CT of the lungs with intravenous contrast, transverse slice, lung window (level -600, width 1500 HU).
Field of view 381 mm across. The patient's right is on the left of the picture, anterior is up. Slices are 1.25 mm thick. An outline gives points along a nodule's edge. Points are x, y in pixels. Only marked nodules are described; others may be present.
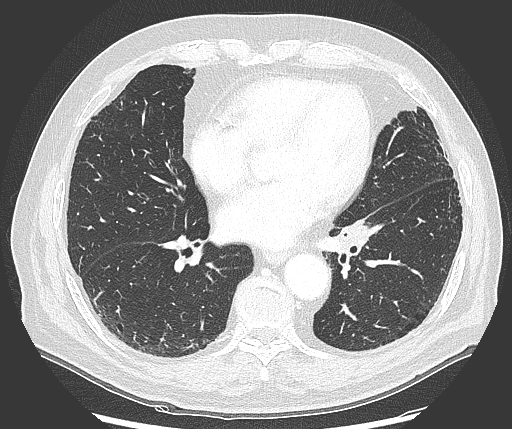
On this image: A solid mass is seen in the left lung; it measures about 30 by 20 mm on this slice. Its outline runs through (373, 230) (368, 226) (364, 226) (364, 221) (358, 221) (355, 224) (344, 228) (337, 237) (339, 242) (339, 252) (350, 255) (350, 249) (355, 246) (357, 250) (361, 248) (367, 242).
Impression: 30 mm solid mass in the left lung.